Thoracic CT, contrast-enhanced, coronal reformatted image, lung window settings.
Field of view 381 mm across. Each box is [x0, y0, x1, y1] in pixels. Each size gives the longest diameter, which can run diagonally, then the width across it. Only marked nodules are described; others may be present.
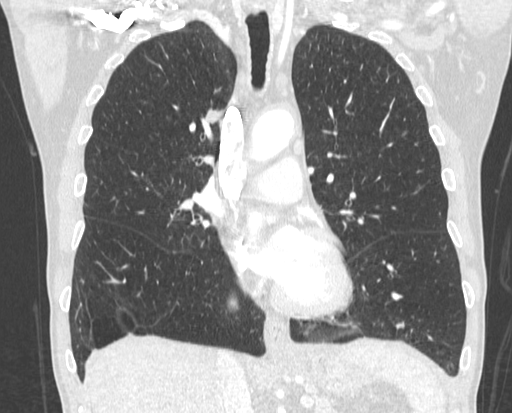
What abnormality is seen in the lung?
There is a solid lung nodule in the right upper lobe, measuring about 12 x 10 mm.
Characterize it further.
It is of uniform soft-tissue density and hides the vessels within it.
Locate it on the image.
Its bounding box is [206, 108, 219, 124].